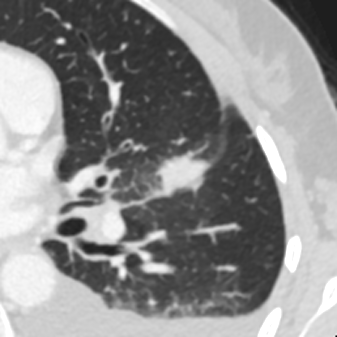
Chest CT, axial slice, magnified, lung window settings.
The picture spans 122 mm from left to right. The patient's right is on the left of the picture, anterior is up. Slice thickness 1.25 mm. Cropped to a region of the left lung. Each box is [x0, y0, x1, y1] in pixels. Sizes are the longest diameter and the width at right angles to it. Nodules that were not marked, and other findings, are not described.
There is a solid mass in the left lung, measuring about 26 x 16 mm. Location on the image: [151, 151, 213, 200].